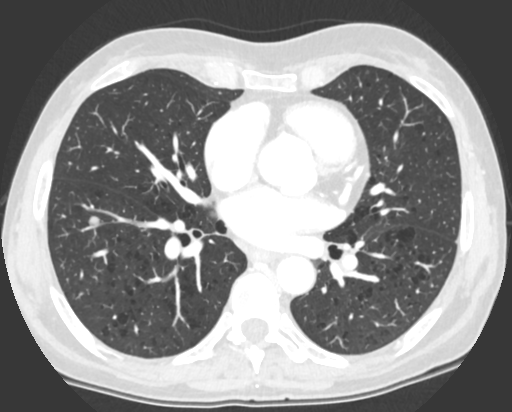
CT of the chest, transverse slice, lung window (level -600, width 1500 HU).
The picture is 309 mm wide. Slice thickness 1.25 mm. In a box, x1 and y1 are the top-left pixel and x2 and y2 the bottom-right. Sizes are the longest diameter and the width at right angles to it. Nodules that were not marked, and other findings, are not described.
Findings: Solid nodule in the right lung, about 0.6 x 0.5 cm. Location on the image: x1=90 y1=217 x2=99 y2=224.